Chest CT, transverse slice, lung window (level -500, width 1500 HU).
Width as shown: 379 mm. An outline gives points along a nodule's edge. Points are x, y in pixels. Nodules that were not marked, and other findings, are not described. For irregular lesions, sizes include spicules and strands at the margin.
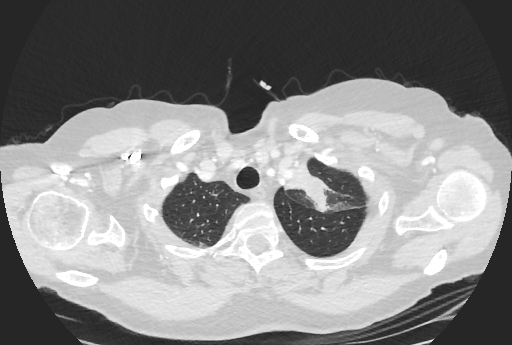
- Findings: There is a solid mass in the left lung, measuring about 4.0 x 3.0 cm.
- Position: Its outline runs through 305,161 285,188 303,189 318,204 318,209 324,211 327,208 324,206 325,197 322,189 328,190 320,180 311,177.
- Impression: Left lung: solid mass, 4.0 cm.